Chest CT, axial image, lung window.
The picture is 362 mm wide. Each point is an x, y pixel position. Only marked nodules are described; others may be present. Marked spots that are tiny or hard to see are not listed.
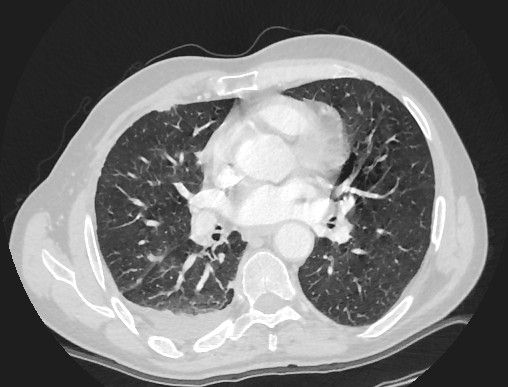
{"findings": "This slice shows at least two nodules. (1) 5 mm nodule in the right lung, posterior, at (139, 281). (2) 13 x 8 mm nodule in the right lung, posterior, surrounded by aerated lung, at (151, 257).", "impression": "Multiple pulmonary nodules in the right lung, up to 13 mm here."}